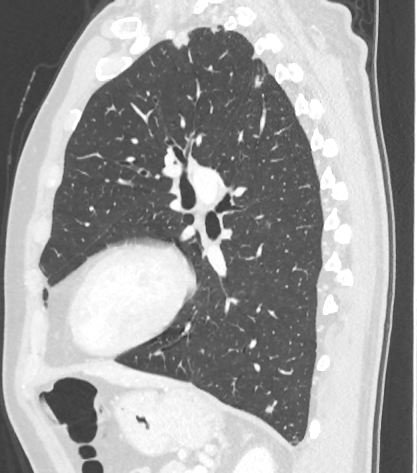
CT of the chest, contrast-enhanced, sagittal reconstruction, lung window settings.
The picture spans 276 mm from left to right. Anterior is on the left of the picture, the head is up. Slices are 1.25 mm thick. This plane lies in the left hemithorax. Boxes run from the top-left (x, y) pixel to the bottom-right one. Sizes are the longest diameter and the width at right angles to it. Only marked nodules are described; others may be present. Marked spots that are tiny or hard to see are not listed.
On this image: At least two nodules are seen on this plane. (1) Solid nodule, 12 x 9 mm, in the left upper lobe, within (174, 33) to (188, 46). (2) 7 mm cluster of touching nodules or irregular nodule in the left upper zone, posteriorly, within (256, 76) to (263, 85).
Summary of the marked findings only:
Multiple pulmonary nodules, up to 12 mm here.